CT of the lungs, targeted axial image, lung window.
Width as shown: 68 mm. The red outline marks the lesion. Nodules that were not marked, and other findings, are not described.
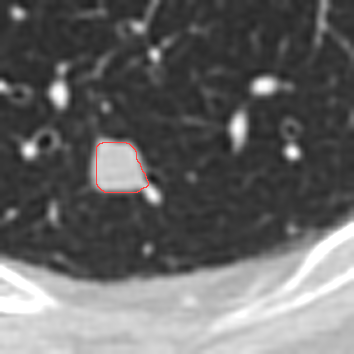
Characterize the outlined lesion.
Solid nodule in the lung, away from the chest wall, about 12 by 10 mm.